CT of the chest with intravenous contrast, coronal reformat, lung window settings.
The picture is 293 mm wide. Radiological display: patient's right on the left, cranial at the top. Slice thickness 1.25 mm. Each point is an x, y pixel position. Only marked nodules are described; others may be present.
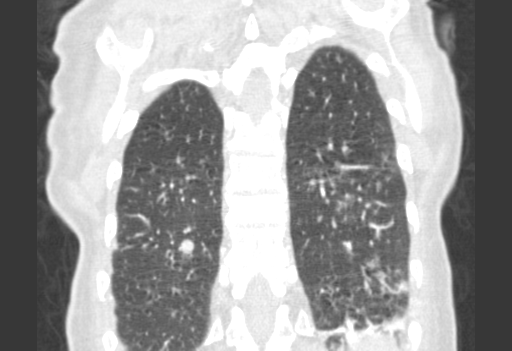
This plane shows a solid nodule of about 1.0 x 0.8 cm in the right lung. It is of uniform soft-tissue density and hides the vessels within it. Location on the image: (188, 245).